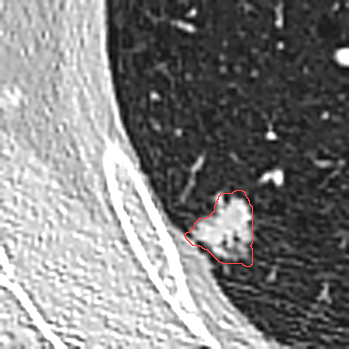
CT of the chest, targeted axial slice, lung window (level -450, width 1500 HU).
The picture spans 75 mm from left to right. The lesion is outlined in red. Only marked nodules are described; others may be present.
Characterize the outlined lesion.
Nodule in the lung, about 16 by 15 mm.